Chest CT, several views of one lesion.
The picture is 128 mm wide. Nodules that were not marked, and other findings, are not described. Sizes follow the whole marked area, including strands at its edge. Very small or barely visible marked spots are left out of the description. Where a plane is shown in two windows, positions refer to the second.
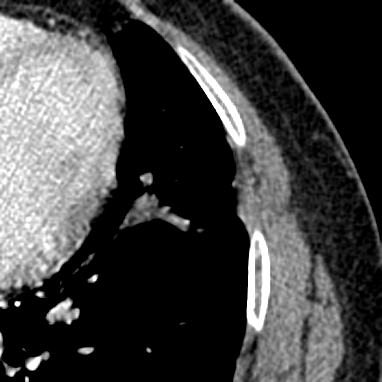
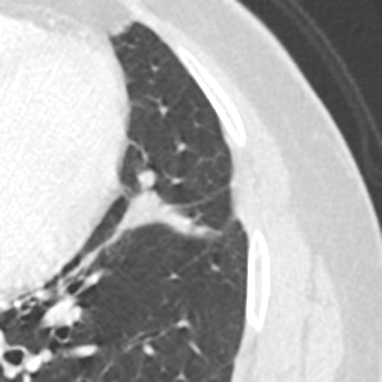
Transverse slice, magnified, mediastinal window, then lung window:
Irregular mass or group of merging nodules in the lung, about 36 x 22 mm. It is dense throughout, with no ground-glass part. It is of soft-tissue attenuation, about 10 HU.
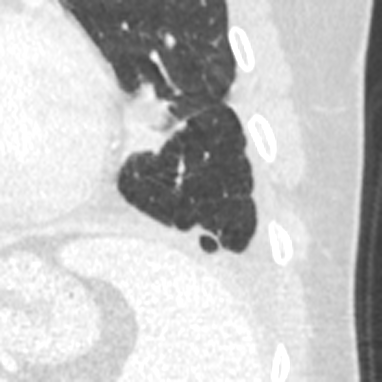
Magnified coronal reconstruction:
There is a solid lesion in the lung, measuring about 24 x 19 mm.
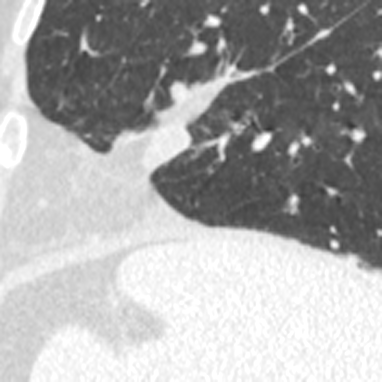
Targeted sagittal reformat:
Group of merging nodules or irregular mass in the lung, about 42 x 18 mm.
Impression: Solid lesion in the lung. It measures 36 x 22 mm on its widest slice and 34 mm from top to bottom, volume about 5.9 mL.